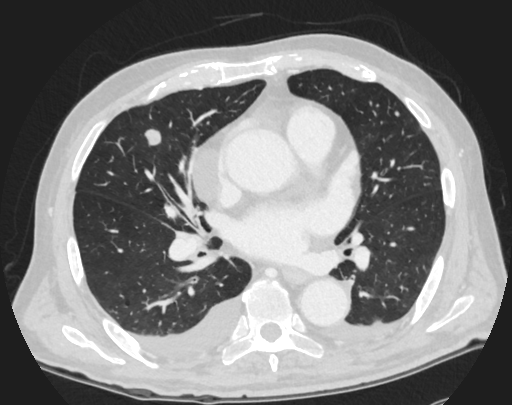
CT of the chest, seven axial slices from top to bottom, lung window (level -450, width 1500 HU).
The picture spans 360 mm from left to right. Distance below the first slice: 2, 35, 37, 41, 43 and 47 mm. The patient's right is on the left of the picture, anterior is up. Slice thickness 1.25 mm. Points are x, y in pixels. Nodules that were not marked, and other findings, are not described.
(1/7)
There is a solid nodule in the right lung, anteriorly, away from the chest wall, measuring about 1.2 x 1.0 cm. Position: (155, 138).
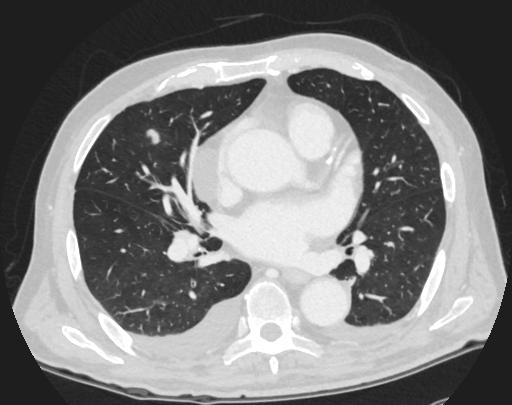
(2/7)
A solid nodule is seen in the right lung, anterior; it measures about 1.0 x 0.6 cm on this slice. Location on the image: (155, 136).
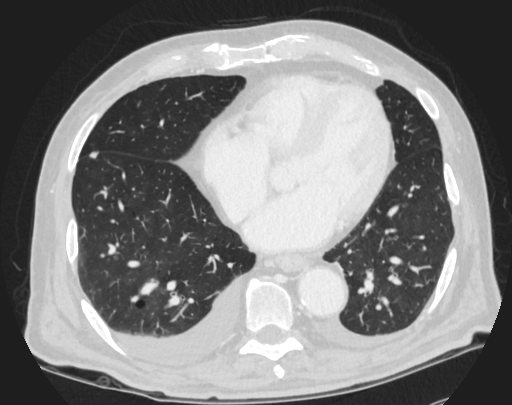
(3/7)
This slice shows a solid nodule of about 0.4 x 0.4 cm in the lower zone of the right lung. It is larger on the slices below. Location on the image: (93, 155).
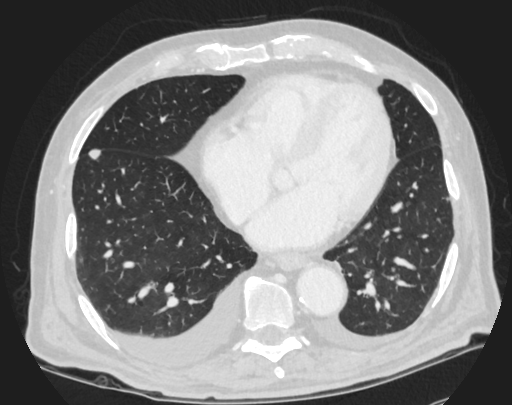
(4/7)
Solid nodule in the right lower zone, about 0.7 x 0.5 cm. Location on the image: (95, 154).
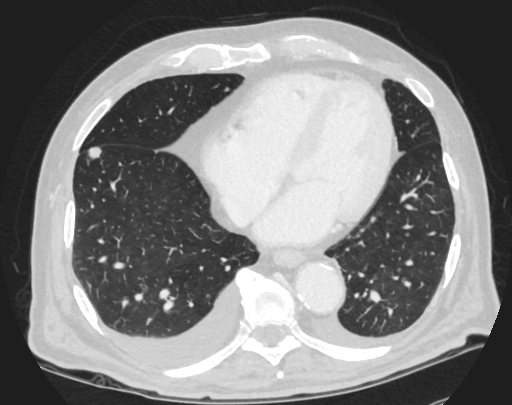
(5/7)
This slice shows a solid nodule of about 0.8 x 0.7 cm in the right lower lung, subpleural. It is of uniform soft-tissue density and hides the vessels within it. Location on the image: (95, 153).
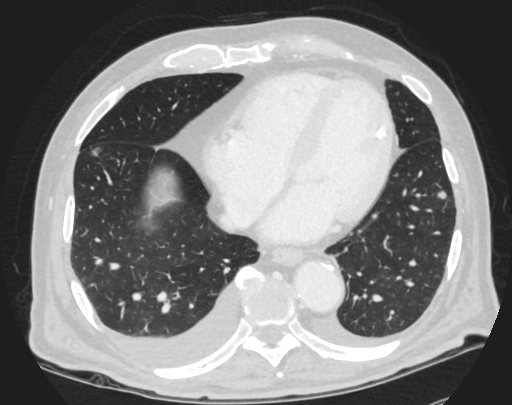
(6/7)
There is a nodule in the left lower zone, measuring about 0.4 x 0.4 cm. It is larger on the slices below. Position: (442, 195).
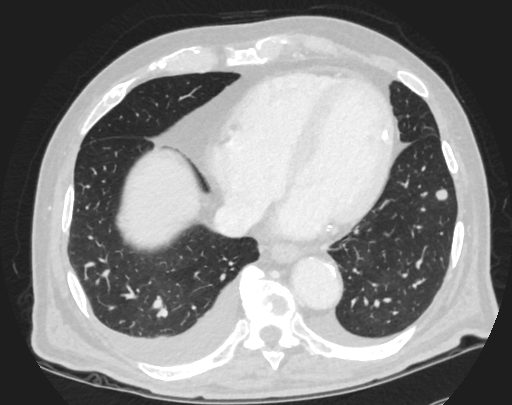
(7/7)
This slice shows a rounded nodule of about 0.8 x 0.7 cm in the lower zone of the left lung, peripheral. Position: (442, 195).
Conclusion: These slices show multiple nodules in both lungs.